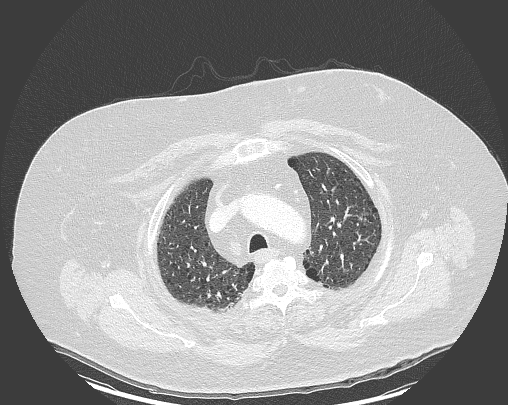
CT of the lungs with intravenous contrast, series of seven axial images, cranial to caudal, lung window (level -600, width 1600 HU).
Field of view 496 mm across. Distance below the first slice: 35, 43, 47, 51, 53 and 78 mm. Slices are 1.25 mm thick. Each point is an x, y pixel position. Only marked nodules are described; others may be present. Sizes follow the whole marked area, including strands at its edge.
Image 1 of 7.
No nodule is marked on this slice.
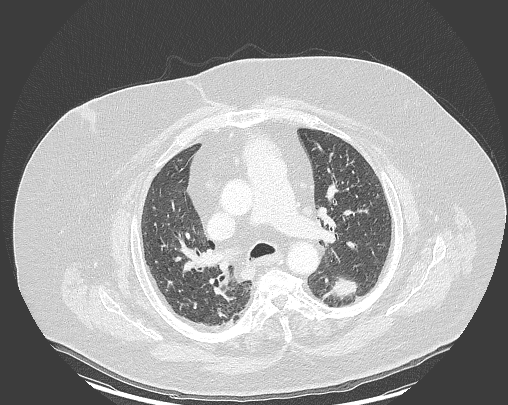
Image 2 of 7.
This slice shows a solid mass of about 36 x 22 mm in the left lung, posteriorly. It is dense throughout, with no ground-glass part. It lies at (342, 288).
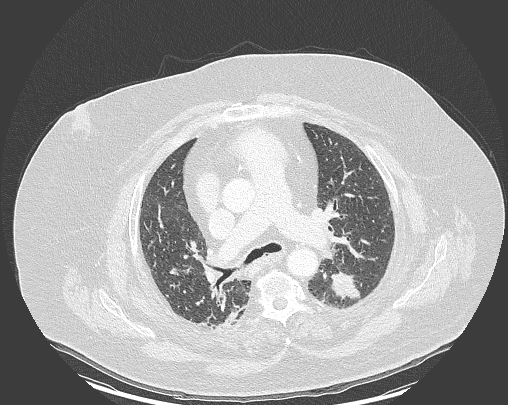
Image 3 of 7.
A solid mass is seen in the left lung, posterior; it measures about 37 x 26 mm on this slice. Location on the image: (343, 285).
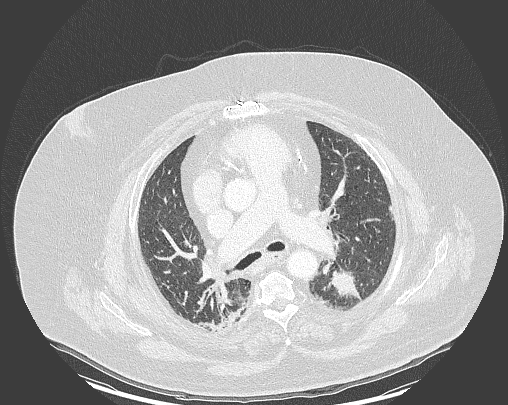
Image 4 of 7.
This slice shows a solid mass of about 40 x 24 mm in the left lung, posterior. Position: (344, 282).
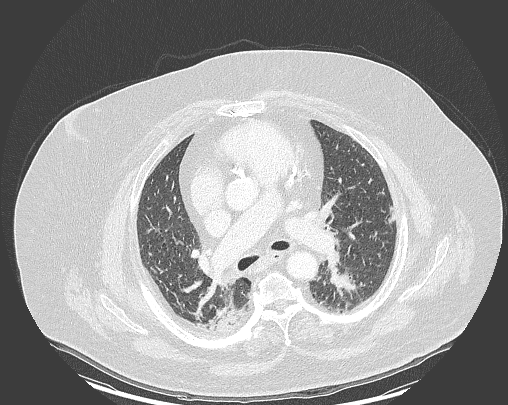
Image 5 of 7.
A solid mass is seen in the left lung, posterior; it measures about 34 x 22 mm on this slice. It lies at (343, 282).
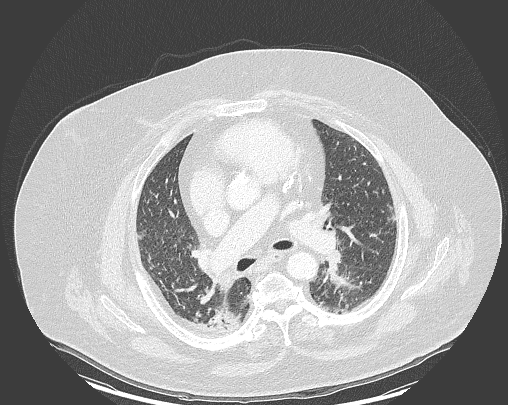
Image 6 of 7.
Two lesions are seen on this slice. (1) 7 x 4 mm solid pulmonary nodule in the mid zone of the right lung, at (139, 237). (2) 33 x 21 mm solid mass in the left lung, posteriorly, at (339, 282).
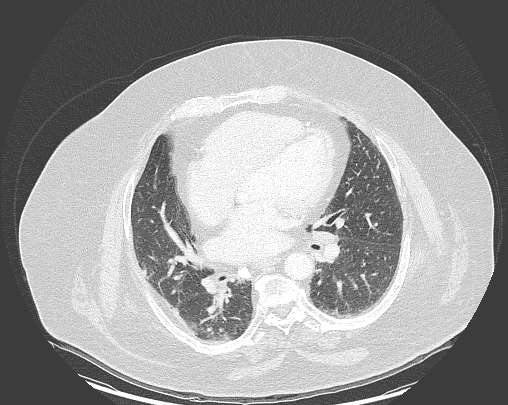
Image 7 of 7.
No nodule is recorded at this level.
Impression: Two lesions are seen on these slices, one in each lung.